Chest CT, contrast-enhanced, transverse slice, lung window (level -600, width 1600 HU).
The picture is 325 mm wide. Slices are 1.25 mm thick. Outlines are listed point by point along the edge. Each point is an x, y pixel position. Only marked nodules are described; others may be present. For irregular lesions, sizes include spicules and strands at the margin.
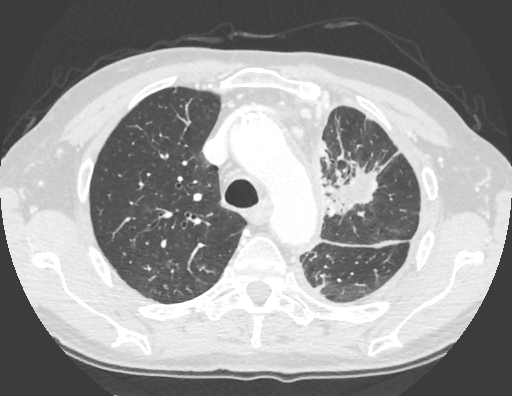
Description: This slice shows a lobulated or irregular solid mass of about 3.1 x 2.2 cm in the left upper lobe. Its edge follows 374,172 366,175 358,169 355,182 349,186 340,179 341,187 334,197 340,197 338,202 344,202 347,209 356,202 367,202 376,187.